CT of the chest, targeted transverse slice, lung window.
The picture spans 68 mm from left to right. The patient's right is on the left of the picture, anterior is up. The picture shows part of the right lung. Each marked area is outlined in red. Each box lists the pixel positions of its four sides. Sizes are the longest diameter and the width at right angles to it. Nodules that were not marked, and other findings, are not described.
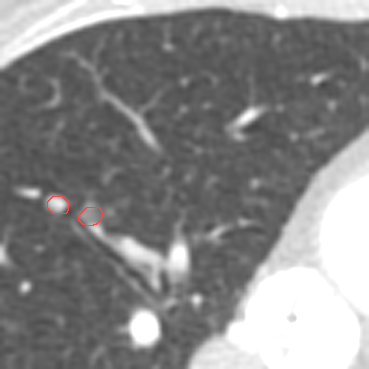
Findings: Two nodules are seen on this slice. (1) Pulmonary nodule, 0.4 x 0.3 cm, in the right lung, within left=49, top=198, right=66, bottom=211. (2) Solid pulmonary nodule, 0.4 x 0.3 cm, in the right lung, within left=80, top=209, right=100, bottom=223.
Impression: Multiple pulmonary nodules, up to 0.4 cm here.